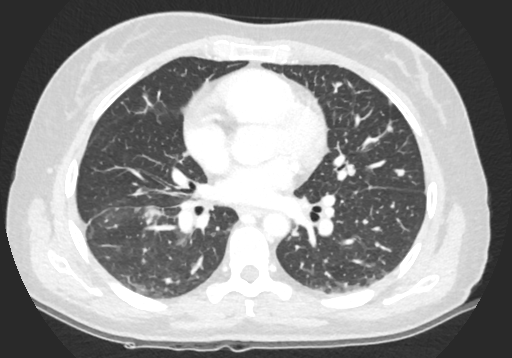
CT of the lungs, contrast-enhanced, transverse slice, lung window.
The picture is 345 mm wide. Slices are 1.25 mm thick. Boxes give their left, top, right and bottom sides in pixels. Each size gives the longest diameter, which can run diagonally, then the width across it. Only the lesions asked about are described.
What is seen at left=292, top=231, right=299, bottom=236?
Pulmonary nodule in the mid zone of the left lung, posterior, against the mediastinum or hilum, about 6 x 4 mm.
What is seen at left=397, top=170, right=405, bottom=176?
Pulmonary nodule in the mid zone of the left lung, about 6 mm.
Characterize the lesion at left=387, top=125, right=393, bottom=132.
Pulmonary nodule in the left mid zone, anteriorly, peripheral, about 6 mm.